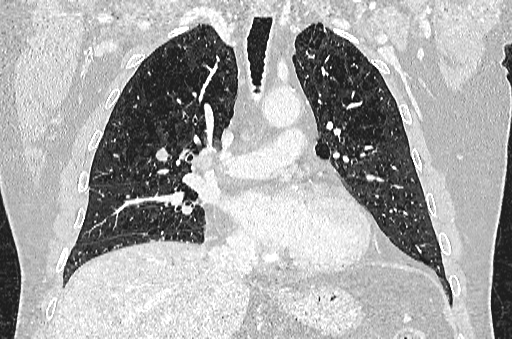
Thoracic CT, contrast-enhanced, coronal reformat, lung window settings.
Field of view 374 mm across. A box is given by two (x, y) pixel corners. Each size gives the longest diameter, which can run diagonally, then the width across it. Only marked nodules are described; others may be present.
On this image: This plane shows a rounded solid nodule of about 1.0 x 0.9 cm in the right mid zone. It is of uniform soft-tissue density and hides the vessels within it. Its bounding box is (156, 151)-(167, 162).